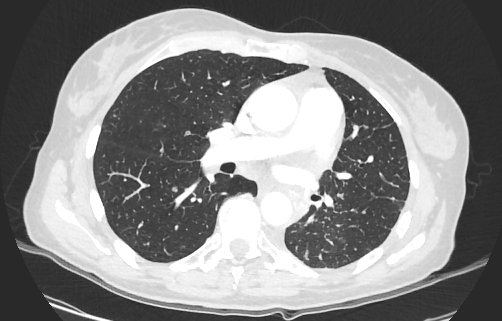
CT of the chest, transverse slice at the level of the middle lung zones, lung window.
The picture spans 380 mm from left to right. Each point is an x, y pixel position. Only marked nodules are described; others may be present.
There are two pulmonary nodules on this slice. (1) 5 mm lung nodule in the mid zone of the right lung, surrounded by aerated lung, at (174, 189). (2) Lung nodule, 5 mm, in the right mid lung, away from the chest wall, at (188, 133).